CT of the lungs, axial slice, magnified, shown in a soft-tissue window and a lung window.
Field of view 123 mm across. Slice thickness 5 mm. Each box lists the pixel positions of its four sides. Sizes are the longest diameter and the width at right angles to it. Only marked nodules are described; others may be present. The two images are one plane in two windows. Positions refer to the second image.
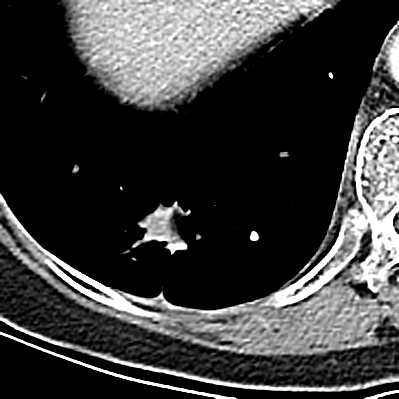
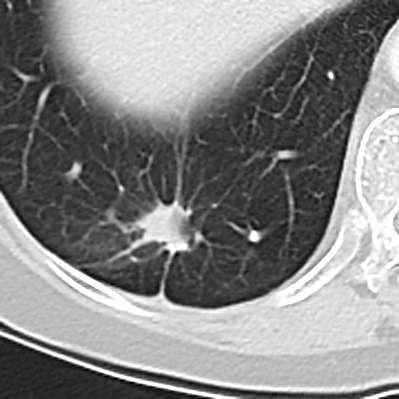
{"findings": "Solid nodule in the lung, about 18 by 15 mm.", "appearance": "It is of soft-tissue attenuation, about 90 HU.", "position": "left=137, top=203, right=191, bottom=249.", "impression": "18 mm solid nodule in the lung."}